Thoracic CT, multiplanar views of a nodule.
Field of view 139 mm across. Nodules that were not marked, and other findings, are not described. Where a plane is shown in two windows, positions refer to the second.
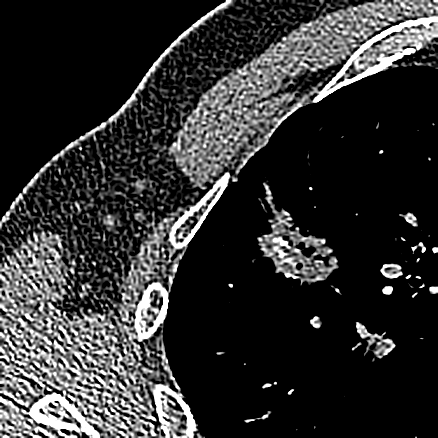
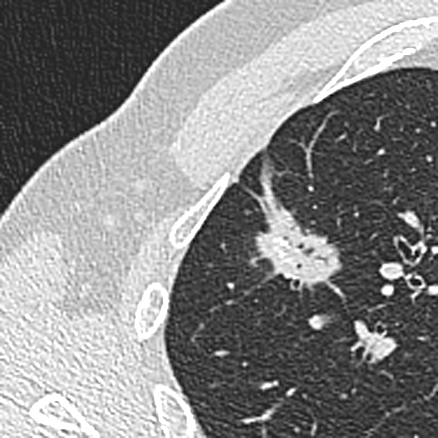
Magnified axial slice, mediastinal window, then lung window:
There is a solid nodule in the lung, measuring about 2.9 x 1.9 cm.
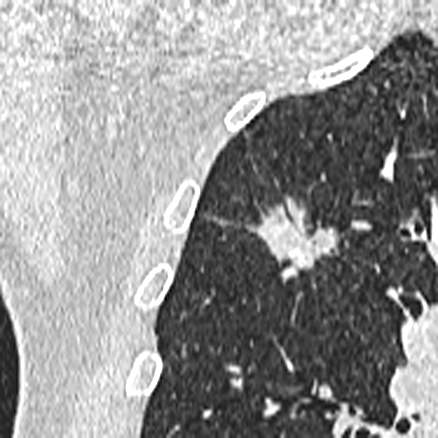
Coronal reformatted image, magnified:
There is a solid nodule in the lung, measuring about 2.6 x 2.0 cm.
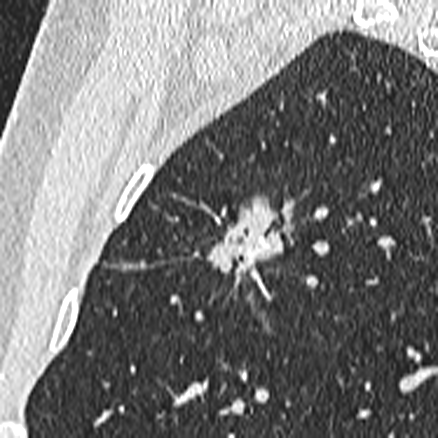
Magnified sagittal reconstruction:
There is a solid nodule in the lung, measuring about 2.6 x 2.0 cm.
IMPRESSION: Solid nodule in the lung. It has a volume of about 5.6 mL and a craniocaudal extent of 24 mm.